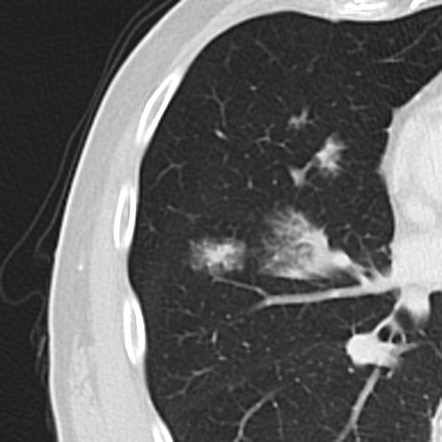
CT of the lungs, three enlarged axial slices from top to bottom, lung window settings.
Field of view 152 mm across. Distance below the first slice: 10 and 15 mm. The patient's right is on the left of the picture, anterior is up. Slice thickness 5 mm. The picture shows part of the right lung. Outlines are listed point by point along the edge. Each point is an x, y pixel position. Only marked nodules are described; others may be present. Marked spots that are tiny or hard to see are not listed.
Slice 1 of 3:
There are three pulmonary nodules on this slice. (1) Nodule, 21 by 18 mm, in the right lung, surrounded by aerated lung, outline (188, 241) (190, 264) (195, 272) (220, 276) (225, 272) (239, 272) (244, 266) (246, 245) (238, 238) (230, 236) (220, 240) (214, 234). (2) Nodule, 27 by 24 mm, in the right lung, surrounded by aerated lung, outline (286, 209) (268, 225) (270, 246) (263, 261) (266, 273) (271, 276) (296, 278) (321, 276) (333, 267) (330, 242) (306, 216) (290, 208). (3) 16 by 12 mm nodule in the right lung, away from the chest wall, outline (335, 131) (315, 153) (318, 165) (334, 178) (340, 173) (340, 159) (347, 147).
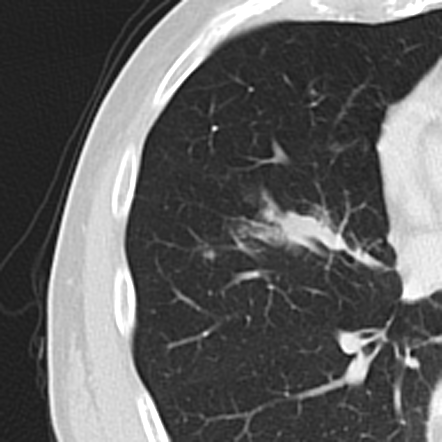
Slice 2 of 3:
There is a nodule in the right lung, measuring about 26 by 14 mm. Outline: (261, 214) (268, 223) (261, 236) (269, 244) (278, 244) (290, 237) (333, 239) (333, 232) (327, 223) (307, 218) (296, 211) (287, 213) (268, 208).
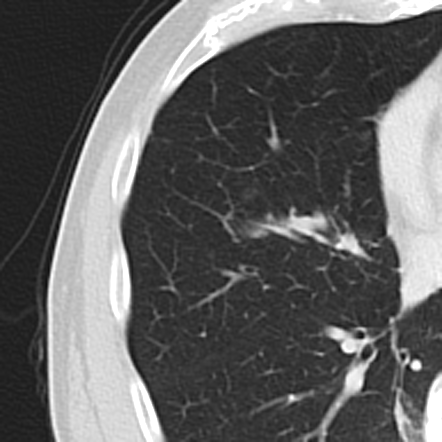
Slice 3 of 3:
A nodule is seen in the right lung; it measures about 16 by 8 mm on this slice. Outline: (329, 227) (329, 221) (321, 211) (301, 213) (284, 221) (289, 228) (326, 230).
IMPRESSION: These slices show multiple nodules in the right lung.